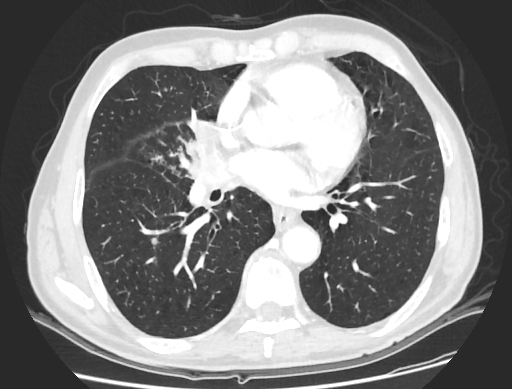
Chest CT with intravenous contrast, axial image, lung window.
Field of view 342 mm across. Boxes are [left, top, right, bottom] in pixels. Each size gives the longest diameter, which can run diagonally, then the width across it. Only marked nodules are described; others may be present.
Description: Two lesions are seen on this slice. (1) 5 mm solid nodule in the right lung, within [152, 239, 158, 245]. (2) Solid lesion, 46 x 30 mm, in the right lung, anterior, within [188, 122, 230, 186].
Conclusion: Multiple pulmonary lesions in the right lung, up to 46 mm here.